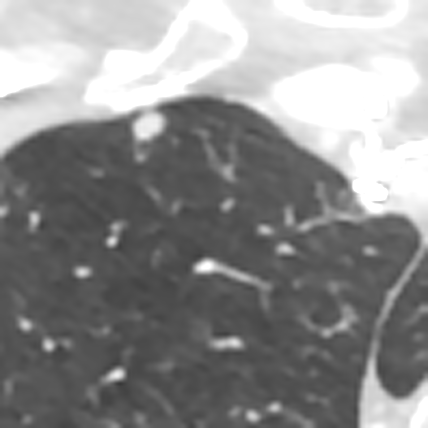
Chest CT, axial image, magnified, lung window.
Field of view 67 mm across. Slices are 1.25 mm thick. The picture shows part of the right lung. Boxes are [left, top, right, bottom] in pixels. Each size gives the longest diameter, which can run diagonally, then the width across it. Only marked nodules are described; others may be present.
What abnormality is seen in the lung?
A pulmonary nodule is seen in the right lung, in contact with the chest wall pleura; it measures about 6 mm on this slice.
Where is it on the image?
It lies within [134, 112, 167, 142].